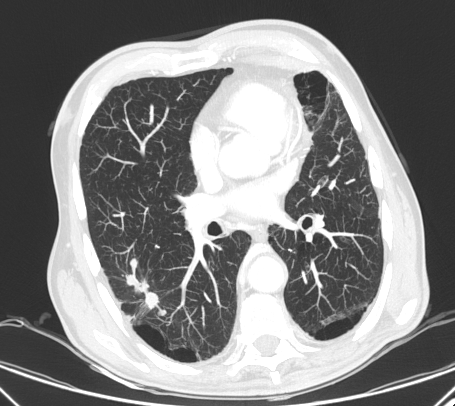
CT of the lungs, contrast-enhanced, 8 mm axial MIP, lung window (level -550, width 1400 HU).
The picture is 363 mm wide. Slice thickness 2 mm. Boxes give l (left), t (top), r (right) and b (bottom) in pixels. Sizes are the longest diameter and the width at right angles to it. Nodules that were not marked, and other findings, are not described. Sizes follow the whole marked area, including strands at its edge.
On this image: This projection shows at least two lesions. (1) Irregular mass or group of merging nodules, 44 by 19 mm, in the right mid lung, posterior, within l=125, t=258, r=159, b=309. (2) Solid nodule, 7 by 5 mm, in the right mid lung, posterior, within l=157, t=310, r=166, b=315.
Conclusion: Multiple pulmonary lesions in the right lung, up to 44 mm here.